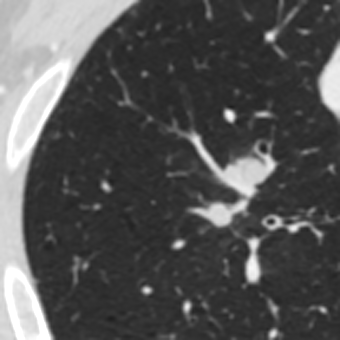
Thoracic CT, series of seven enlarged axial images, cranial to caudal, lung window.
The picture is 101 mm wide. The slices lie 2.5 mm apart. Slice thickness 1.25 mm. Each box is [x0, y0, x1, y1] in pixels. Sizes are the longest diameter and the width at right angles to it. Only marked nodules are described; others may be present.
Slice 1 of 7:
A solid nodule is seen in the lung; it measures about 14 by 10 mm on this slice. This slice passes near its upper edge. Position: [227, 158, 273, 190].
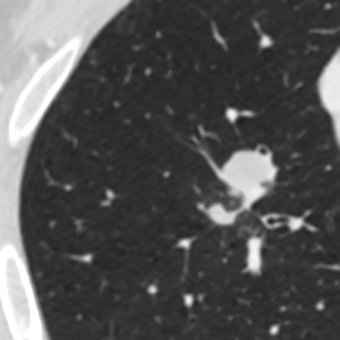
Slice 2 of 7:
This slice shows a solid nodule of about 16 by 13 mm in the lung. It lies within [224, 152, 275, 195].
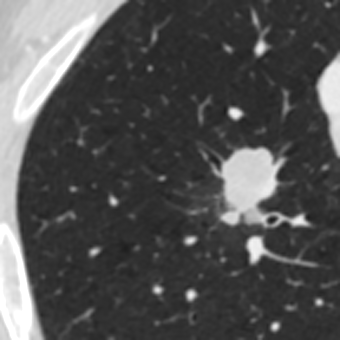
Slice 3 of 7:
A solid nodule is seen in the lung, away from the chest wall; it measures about 20 by 16 mm on this slice. Position: [224, 149, 275, 209].
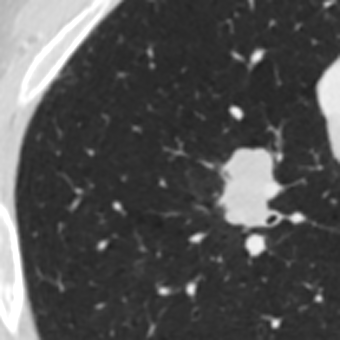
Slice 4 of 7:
A solid nodule is seen in the lung, away from the chest wall; it measures about 23 by 17 mm on this slice. It is of uniform soft-tissue density and hides the vessels within it. It lies within [224, 151, 273, 223].
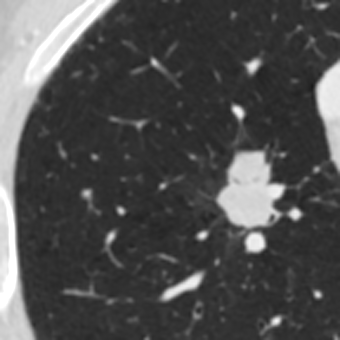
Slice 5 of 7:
There is a solid nodule in the lung, surrounded by aerated lung, measuring about 22 by 17 mm. Its bounding box is [217, 153, 273, 223].
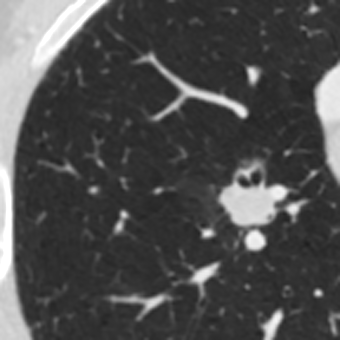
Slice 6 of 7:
This slice shows a solid nodule of about 16 by 12 mm in the lung. It lies within [220, 187, 273, 226].
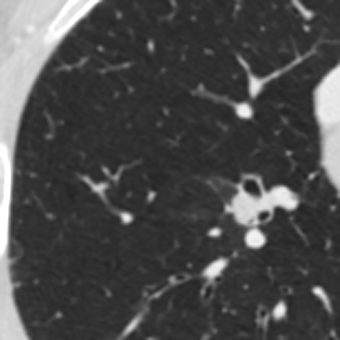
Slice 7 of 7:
This slice shows a solid nodule of about 9 mm in the lung. This slice passes near its lower edge. Location on the image: [231, 196, 259, 223].
Summary: Solid nodule in the lung. It has a volume of about 2.8 mL and a craniocaudal extent of 16 mm.